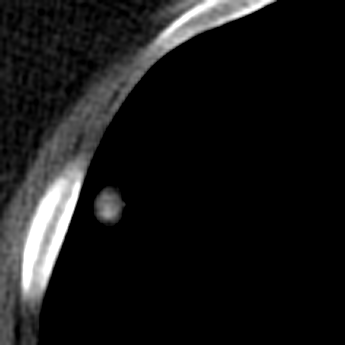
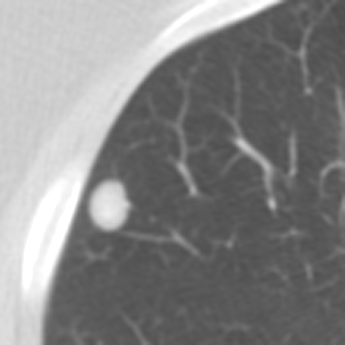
CT of the chest, magnified axial slice, mediastinal window, then lung window.
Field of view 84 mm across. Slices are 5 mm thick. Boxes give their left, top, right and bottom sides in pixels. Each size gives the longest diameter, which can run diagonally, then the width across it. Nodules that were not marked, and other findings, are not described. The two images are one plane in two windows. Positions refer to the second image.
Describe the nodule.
Solid nodule in the lung, about 1.4 x 1.1 cm.
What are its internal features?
It is dense throughout, with no ground-glass part.
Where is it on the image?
Position: left=89, top=177, right=132, bottom=233.